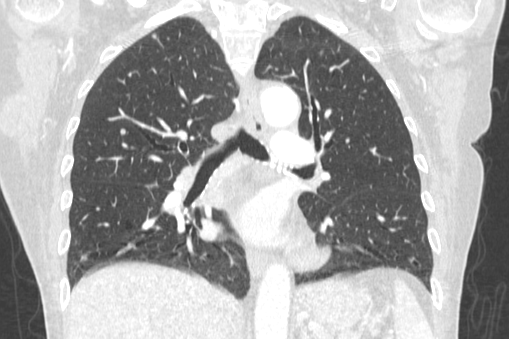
Thoracic CT, contrast-enhanced, coronal reformatted image, lung window.
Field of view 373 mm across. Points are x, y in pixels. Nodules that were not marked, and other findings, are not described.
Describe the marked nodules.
There are three pulmonary nodules on this plane. (1) 0.5 x 0.5 cm nodule in the right upper lung, at (123, 131). (2) Solid nodule, 0.3 x 0.3 cm, in the apical zone of the right lung, at (155, 35). (3) Nodule, 0.3 x 0.3 cm, in the left apical lung, at (321, 52).